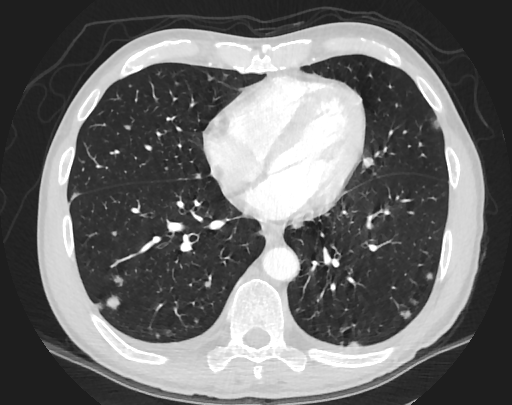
CT of the chest with intravenous contrast, six axial slices from top to bottom, lung window settings.
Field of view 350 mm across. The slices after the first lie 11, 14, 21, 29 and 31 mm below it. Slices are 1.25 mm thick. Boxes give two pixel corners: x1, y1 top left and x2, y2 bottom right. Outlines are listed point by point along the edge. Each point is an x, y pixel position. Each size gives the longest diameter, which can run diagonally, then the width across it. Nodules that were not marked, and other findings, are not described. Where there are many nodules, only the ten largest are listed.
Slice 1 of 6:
Numerous pulmonary nodules are seen on this slice. (1) 0.6 x 0.5 cm nodule in the right lower zone, posterior, abutting the pleura, within x1=95 y1=303 x2=103 y2=310. (2) Nodule, 1.0 x 0.9 cm, in the right lower lung, posterior, in contact with the chest wall pleura, outline 111,296 105,302 107,302 108,306 116,310 120,302 117,296. (3) Nodule, 0.8 x 0.6 cm, in the right lower lung, posteriorly, within x1=114 y1=275 x2=123 y2=285. (4) 0.5 x 0.5 cm nodule in the lower zone of the right lung, within x1=196 y1=173 x2=202 y2=179. (5) Nodule, 0.5 x 0.4 cm, in the right lower zone, posteriorly, surrounded by aerated lung, within x1=205 y1=281 x2=211 y2=286. (6) Nodule, 0.9 x 0.4 cm, in the left lower zone, posteriorly, within x1=348 y1=341 x2=360 y2=346. (7) 0.9 x 0.8 cm nodule in the left lower lung, within x1=363 y1=158 x2=374 y2=168. (8) 0.7 x 0.6 cm nodule in the left lower zone, posterior, within x1=402 y1=310 x2=411 y2=319. (9) 0.5 x 0.5 cm nodule in the left lower lung, posterior, subpleural, within x1=426 y1=272 x2=432 y2=279. (10) 0.6 x 0.4 cm nodule in the lower zone of the left lung, anterior, abutting the pleura, within x1=433 y1=119 x2=439 y2=128.
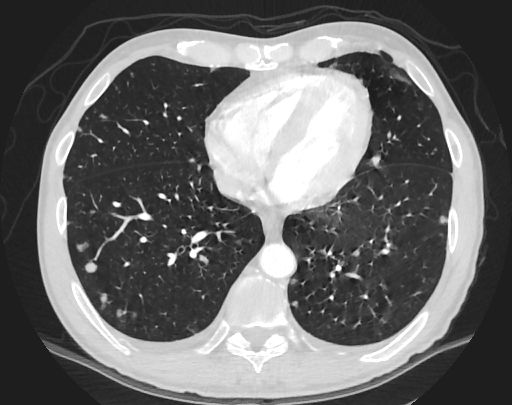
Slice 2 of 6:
This slice shows many nodules. (1) 0.9 x 0.7 cm nodule in the lower zone of the right lung, within x1=77 y1=242 x2=89 y2=252. (2) Nodule, 1.0 x 0.8 cm, in the right lower zone, posteriorly, within x1=85 y1=261 x2=98 y2=273. (3) Nodule, 0.6 x 0.4 cm, in the right lower zone, anterior, close to the pleura, within x1=99 y1=113 x2=107 y2=119. (4) Nodule, 1.2 x 0.6 cm, in the right lower zone, posteriorly, within x1=100 y1=292 x2=107 y2=309. (5) 0.6 x 0.5 cm nodule in the lower zone of the right lung, posteriorly, within x1=116 y1=309 x2=122 y2=317. (6) 0.9 x 0.5 cm nodule in the right lower lung, surrounded by aerated lung, within x1=199 y1=255 x2=209 y2=264. (7) 0.6 x 0.5 cm nodule in the lower zone of the left lung, posteriorly, within x1=292 y1=301 x2=298 y2=308. (8) Nodule, 0.7 x 0.5 cm, in the left lower zone, away from the chest wall, within x1=352 y1=248 x2=360 y2=257. (9) Nodule, 0.9 x 0.7 cm, in the left lower zone, within x1=371 y1=155 x2=381 y2=166. (10) Nodule, 0.7 x 0.6 cm, in the left lower zone, in contact with the chest wall pleura, within x1=439 y1=215 x2=448 y2=224.
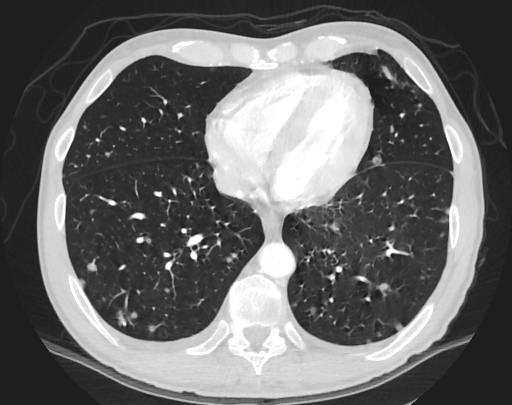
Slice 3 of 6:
Numerous pulmonary nodules are seen on this slice. (1) 0.7 x 0.3 cm nodule in the right lower zone, posteriorly, abutting the pleura, at (82, 281). (2) Nodule, 0.8 x 0.7 cm, in the right lower zone, posteriorly, within x1=88 y1=263 x2=97 y2=271. (3) 0.8 x 0.6 cm nodule in the lower zone of the right lung, posteriorly, within x1=119 y1=312 x2=125 y2=323. (4) 0.6 x 0.5 cm nodule in the right lower zone, posterior, within x1=131 y1=311 x2=137 y2=318. (5) 0.9 x 0.6 cm cluster of touching nodules or irregular nodule in the lower zone of the right lung, within x1=225 y1=253 x2=237 y2=263. (6) 0.6 x 0.5 cm nodule in the left lower lung, posteriorly, surrounded by aerated lung, within x1=310 y1=307 x2=317 y2=315. (7) Nodule, 0.7 x 0.6 cm, in the left lower zone, within x1=372 y1=156 x2=381 y2=164. (8) 0.7 x 0.6 cm nodule in the left lower zone, posterior, surrounded by aerated lung, within x1=380 y1=284 x2=389 y2=292. (9) Nodule, 0.6 x 0.5 cm, in the lower zone of the left lung, posteriorly, against the costal pleura, within x1=396 y1=323 x2=403 y2=331. (10) 0.6 x 0.5 cm nodule in the lower zone of the left lung, abutting the pleura, within x1=441 y1=217 x2=448 y2=223.
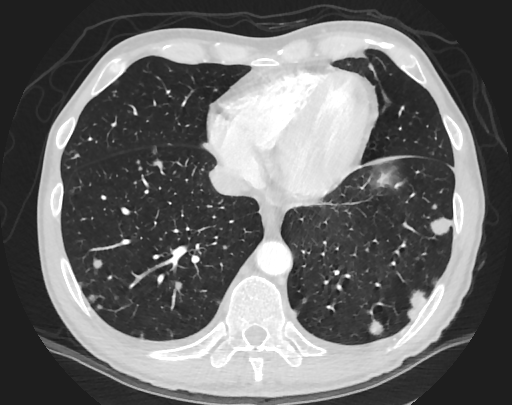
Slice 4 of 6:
This slice shows many nodules. (1) 0.6 x 0.5 cm nodule in the right lower zone, posterior, in contact with the chest wall pleura, within x1=88 y1=294 x2=96 y2=303. (2) 0.9 x 0.7 cm nodule in the right lower zone, posteriorly, within x1=93 y1=258 x2=103 y2=269. (3) 0.4 x 0.4 cm nodule in the right lower zone, posteriorly, in contact with the chest wall pleura, at (100, 306). (4) Nodule, 0.3 x 0.3 cm, in the right lower lung, surrounded by aerated lung, at (138, 162). (5) Nodule, 0.4 x 0.3 cm, in the lower zone of the right lung, away from the chest wall, at (140, 169). (6) 0.7 x 0.6 cm nodule in the lower zone of the right lung, away from the chest wall, within x1=154 y1=159 x2=162 y2=168. (7) Nodule, 0.4 x 0.4 cm, in the left lower zone, posterior, at (305, 300). (8) Nodule, 1.2 x 1.0 cm, in the left lower zone, posterior, outline 374,319 370,324 370,332 374,335 378,335 384,330 384,328. (9) Nodule, 2.2 x 1.1 cm, in the left lower lung, posteriorly, outline 419,289 417,291 414,290 412,294 413,298 410,300 412,307 408,310 408,316 410,319 418,313 425,303 425,298 423,296 425,295 425,293. (10) 1.6 x 1.2 cm solid nodule in the left lower lobe, outline 451,219 442,216 431,224 433,232 437,235 446,233 452,226.
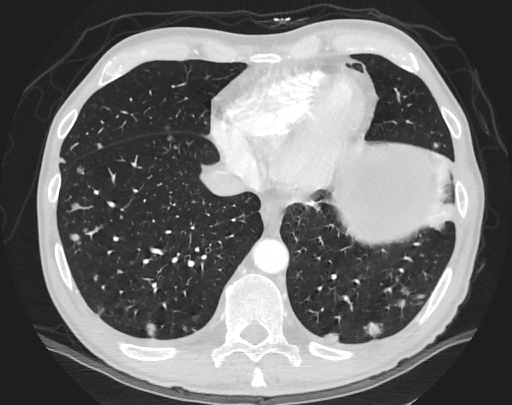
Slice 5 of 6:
Ten nodules are seen on this slice. (1) Nodule, 0.7 x 0.6 cm, in the lower zone of the right lung, close to the pleura, within x1=70 y1=233 x2=79 y2=241. (2) Nodule, 0.6 x 0.5 cm, in the right lower zone, peripheral, within x1=71 y1=203 x2=78 y2=210. (3) 0.5 x 0.4 cm nodule in the right lower lung, at (79, 171). (4) 0.6 x 0.3 cm nodule in the right lower zone, surrounded by aerated lung, within x1=97 y1=144 x2=103 y2=149. (5) Nodule, 1.0 x 0.6 cm, in the right lower zone, posterior, within x1=148 y1=324 x2=155 y2=337. (6) 1.1 x 0.8 cm nodule in the left lower zone, posteriorly, outline 324,335 324,337 327,339 337,341 339,338 338,332 330,332. (7) 1.2 x 0.9 cm nodule in the lower zone of the left lung, posteriorly, outline 369,323 368,333 371,336 379,336 382,332 382,328 375,323. (8) Nodule, 0.7 x 0.4 cm, in the left lower zone, posteriorly, within x1=398 y1=299 x2=404 y2=308. (9) Nodule, 0.6 x 0.5 cm, in the left lower lung, posterior, within x1=402 y1=287 x2=409 y2=295. (10) Nodule, 0.6 x 0.4 cm, in the left lower lung, at (435, 143).
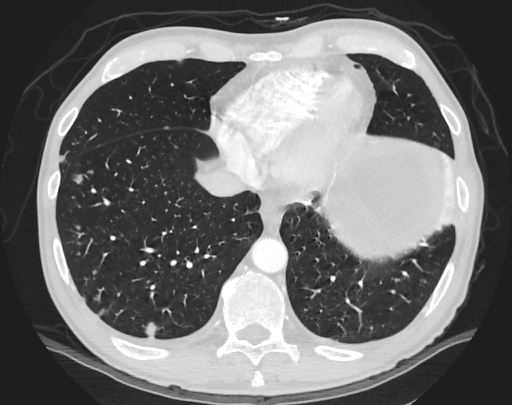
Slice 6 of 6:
There are three pulmonary nodules on this slice. (1) 0.5 x 0.5 cm nodule in the right lower zone, against the costal pleura, within x1=58 y1=155 x2=64 y2=161. (2) Nodule, 0.6 x 0.5 cm, in the right lower zone, within x1=75 y1=175 x2=82 y2=183. (3) 1.1 x 0.9 cm nodule in the right lower lung, posteriorly, in contact with the chest wall pleura, within x1=145 y1=321 x2=157 y2=337.
Summary: Multiple pulmonary nodules in both lungs.